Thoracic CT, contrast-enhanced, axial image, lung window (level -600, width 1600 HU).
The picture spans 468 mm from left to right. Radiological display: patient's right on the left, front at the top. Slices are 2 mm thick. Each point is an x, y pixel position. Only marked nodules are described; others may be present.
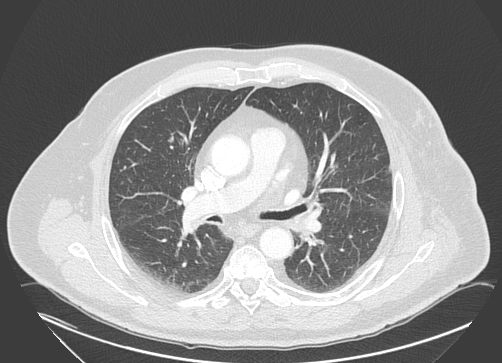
Findings: This slice shows a nodule of about 7 x 5 mm in the right mid lung, anteriorly. Location on the image: (171, 140).